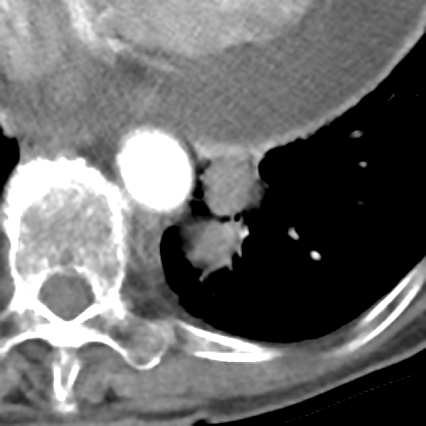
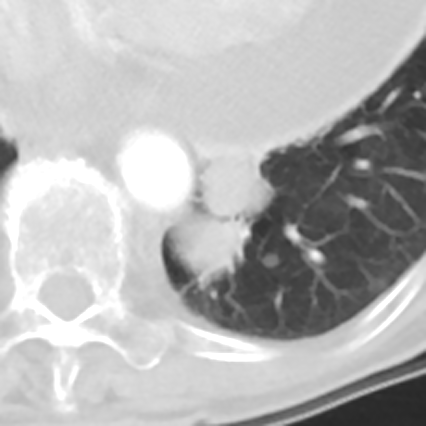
CT of the chest, targeted axial image, shown in a soft-tissue window and a lung window.
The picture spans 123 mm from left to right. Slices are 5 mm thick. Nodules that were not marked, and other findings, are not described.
A solid mass is seen in the lung; it measures about 42 by 24 mm on this slice. It is of uniform soft-tissue density and hides the vessels within it. On the soft-tissue window it remains visible, about 40 HU.